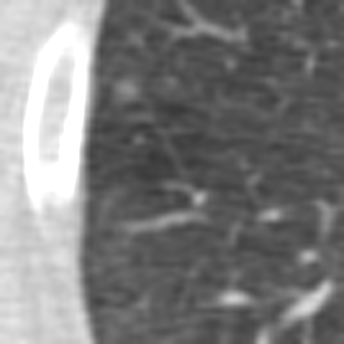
Chest CT, axial image, magnified, lung window.
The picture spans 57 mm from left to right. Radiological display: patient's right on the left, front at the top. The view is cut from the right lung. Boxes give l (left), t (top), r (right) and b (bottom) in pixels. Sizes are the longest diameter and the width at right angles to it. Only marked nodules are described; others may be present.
Nodule in the right lung, close to the pleura, about 0.5 x 0.5 cm. Location on the image: l=113, t=77, r=143, b=105.